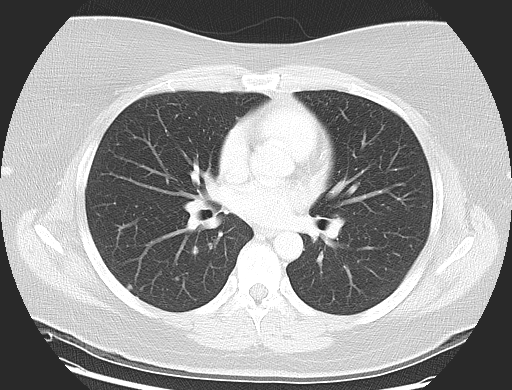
CT of the lungs, axial slice, lung window settings.
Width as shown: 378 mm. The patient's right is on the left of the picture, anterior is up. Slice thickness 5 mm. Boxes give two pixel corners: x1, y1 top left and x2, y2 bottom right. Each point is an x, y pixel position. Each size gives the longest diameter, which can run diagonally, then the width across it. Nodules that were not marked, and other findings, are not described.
Description: Four nodules are seen on this slice. (1) Nodule, 0.6 x 0.6 cm, in the right lung, posteriorly, in contact with the chest wall pleura, within x1=127 y1=284 x2=134 y2=291. (2) Nodule, 0.4 x 0.4 cm, in the right lung, posterior, surrounded by aerated lung, at (178, 279). (3) Nodule, 0.7 x 0.5 cm, in the right lung, posterior, surrounded by aerated lung, within x1=193 y1=246 x2=199 y2=255. (4) Nodule, 0.6 x 0.5 cm, in the right lung, surrounded by aerated lung, at (211, 245).
Summary: Four pulmonary nodules in the right lung, the largest 0.7 cm on this slice.